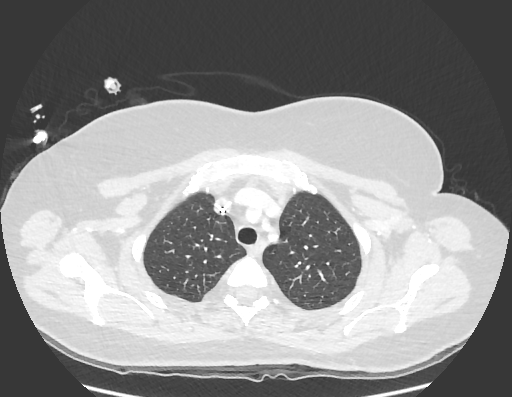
CT of the lungs, four axial slices from top to bottom, lung window (level -600, width 1500 HU).
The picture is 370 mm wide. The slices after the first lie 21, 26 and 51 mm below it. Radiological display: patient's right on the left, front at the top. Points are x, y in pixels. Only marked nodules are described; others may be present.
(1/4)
No nodule is recorded at this level.
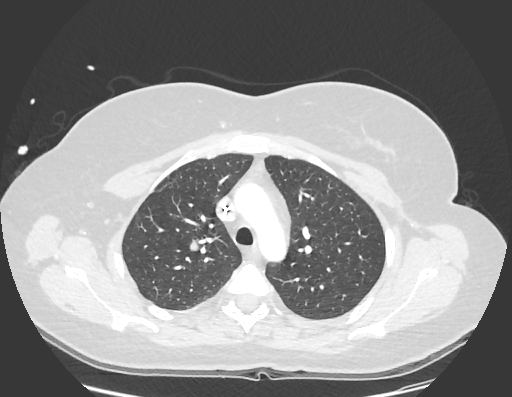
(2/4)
Solid nodule in the right lung, about 9 by 6 mm. Location on the image: (194, 246).
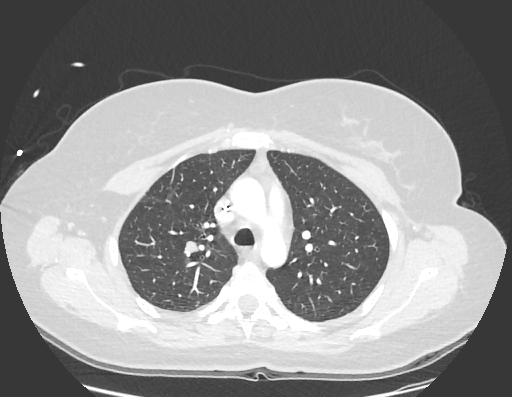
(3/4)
It measures about 10 by 10 mm on this slice. It is of uniform soft-tissue density and hides the vessels within it. It lies at (192, 247).
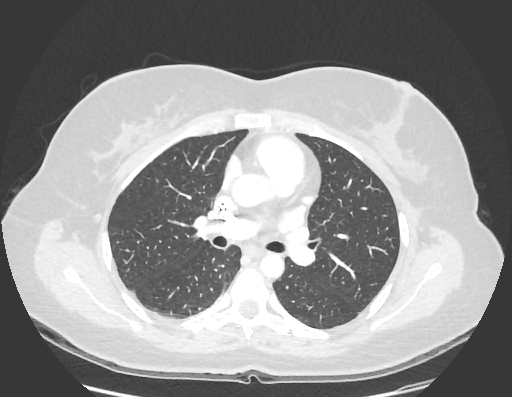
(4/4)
No nodule is recorded at this level.
IMPRESSION: Solid nodule in the right lung, up to 10 mm on these images.